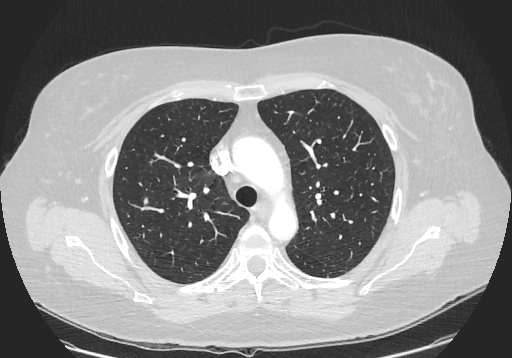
Chest CT, contrast-enhanced, transverse slice, lung window (level -500, width 1500 HU).
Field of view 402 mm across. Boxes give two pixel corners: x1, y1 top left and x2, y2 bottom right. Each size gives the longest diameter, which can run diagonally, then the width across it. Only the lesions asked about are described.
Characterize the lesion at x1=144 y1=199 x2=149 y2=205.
Lung nodule in the right upper lung, away from the chest wall, about 0.5 x 0.4 cm.